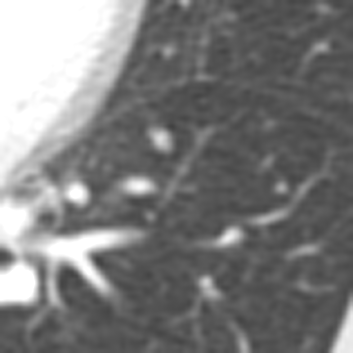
CT of the lungs, targeted transverse slice, lung window.
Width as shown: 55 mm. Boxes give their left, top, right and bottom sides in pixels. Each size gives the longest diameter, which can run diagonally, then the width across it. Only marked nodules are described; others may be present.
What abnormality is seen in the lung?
Nodule in the lung, away from the chest wall, about 0.4 x 0.3 cm.
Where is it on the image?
It lies within left=152, top=130, right=173, bottom=155.